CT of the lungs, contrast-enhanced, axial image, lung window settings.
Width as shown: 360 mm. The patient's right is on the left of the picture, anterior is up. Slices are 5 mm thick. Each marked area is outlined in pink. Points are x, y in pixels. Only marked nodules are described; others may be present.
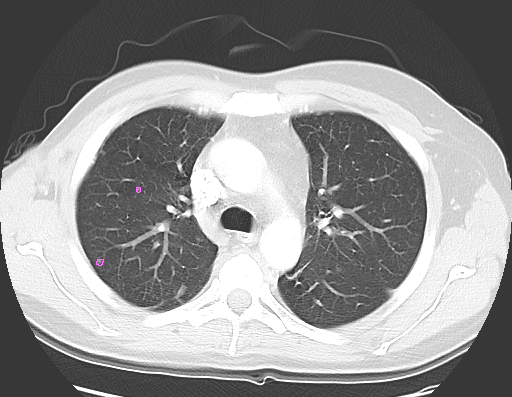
There are two pulmonary nodules on this slice. (1) Nodule, 4 mm, in the right upper lung, posterior, close to the pleura, at (99, 262). (2) 3 mm nodule in the right upper zone, surrounded by aerated lung, at (138, 189).